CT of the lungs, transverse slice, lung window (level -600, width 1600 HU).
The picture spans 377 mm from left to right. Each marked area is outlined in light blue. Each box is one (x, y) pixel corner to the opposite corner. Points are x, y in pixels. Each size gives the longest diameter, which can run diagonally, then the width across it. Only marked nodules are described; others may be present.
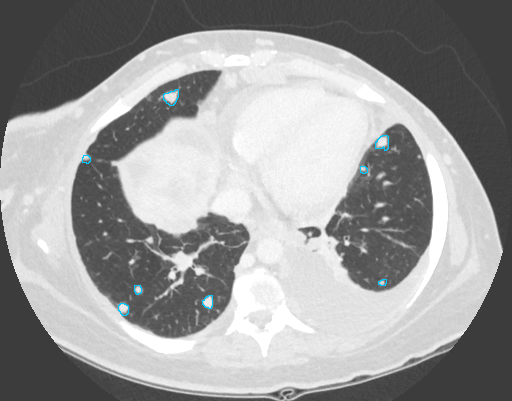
Findings: There are eight pulmonary nodules on this slice. (1) Lung nodule, 5 mm, in the lower zone of the right lung, within (83, 156) to (89, 162). (2) 8 by 6 mm lung nodule in the right lower zone, posteriorly, within (119, 304) to (127, 314). (3) 6 mm lung nodule in the lower zone of the right lung, posteriorly, at (137, 288). (4) Lung nodule, 12 by 9 mm, in the right lower zone, anteriorly, within (164, 90) to (177, 104). (5) 9 by 7 mm lung nodule in the lower zone of the right lung, posteriorly, within (203, 296) to (211, 307). (6) 5 mm lung nodule in the left lower zone, anteriorly, at (363, 169). (7) 11 by 9 mm lung nodule in the left lower zone, anteriorly, within (376, 136) to (387, 149). (8) Lung nodule, 5 by 3 mm, in the left lower lung, posterior, within (379, 280) to (385, 284).
Summary: Eight pulmonary nodules in both lungs, the largest 12 mm on this slice.